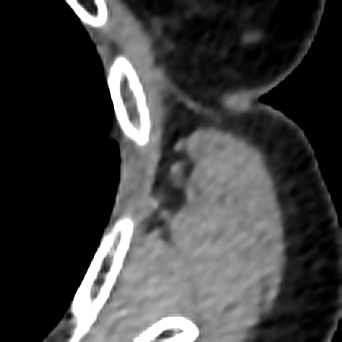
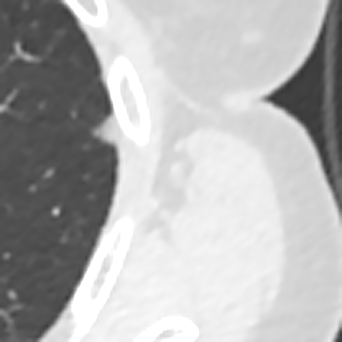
Thoracic CT, magnified axial slice, shown in a soft-tissue window and a lung window.
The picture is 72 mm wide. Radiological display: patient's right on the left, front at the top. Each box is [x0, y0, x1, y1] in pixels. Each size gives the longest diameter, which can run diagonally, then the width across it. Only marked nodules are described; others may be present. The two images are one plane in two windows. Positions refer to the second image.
Description: Nodule in the lung, in contact with the chest wall pleura, about 6 mm. Position: [96, 119, 117, 147].
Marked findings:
Nodule in the lung, 6 mm.